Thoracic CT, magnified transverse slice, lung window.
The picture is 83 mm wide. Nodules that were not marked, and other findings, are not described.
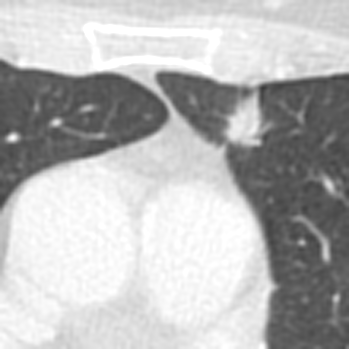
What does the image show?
There is a solid nodule in the lung, measuring about 15 x 10 mm.